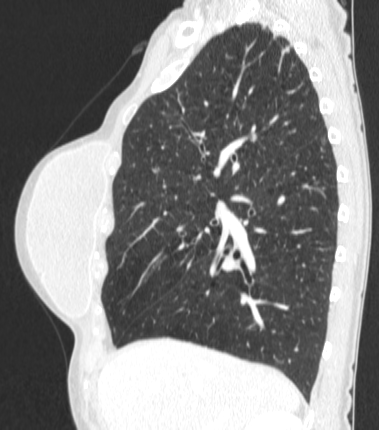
Thoracic CT, sagittal reconstruction, lung window.
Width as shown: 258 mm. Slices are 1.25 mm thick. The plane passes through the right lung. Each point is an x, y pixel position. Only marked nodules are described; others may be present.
FINDINGS: Pulmonary nodule in the right upper lobe, posterior, about 8 by 5 mm. It lies at (287, 48).
IMPRESSION: Right upper lobe: pulmonary nodule, mean diameter 7 mm.